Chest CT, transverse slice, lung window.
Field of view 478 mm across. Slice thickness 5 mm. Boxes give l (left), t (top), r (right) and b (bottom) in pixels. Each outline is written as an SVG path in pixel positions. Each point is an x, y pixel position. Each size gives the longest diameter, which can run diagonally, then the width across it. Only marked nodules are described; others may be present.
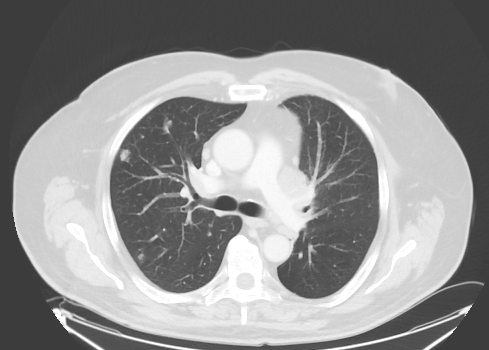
FINDINGS: This slice shows six pulmonary lesions. (1) 1.5 x 1.3 cm nodule in the right lung, peripheral, within l=119, t=149, r=130, b=163. (2) Nodule, 0.7 x 0.6 cm, in the right lung, posterior, close to the pleura, at (141, 257). (3) 1.1 x 0.7 cm nodule in the right lung, anteriorly, within l=165, t=121, r=171, b=131. (4) Nodule, 0.5 x 0.4 cm, in the right lung, away from the chest wall, at (210, 225). (5) 0.5 x 0.4 cm nodule in the right lung, away from the chest wall, at (210, 233). (6) 3.9 x 2.6 cm solid mass in the left upper lobe, outline M296 156L295 157L296 166L293 168L289 166H286L284 168L281 178V182L292 194L301 195L304 194L308 189L307 175L298 169V157Z.
IMPRESSION: Six pulmonary lesions in both lungs, the largest 3.9 cm on this slice.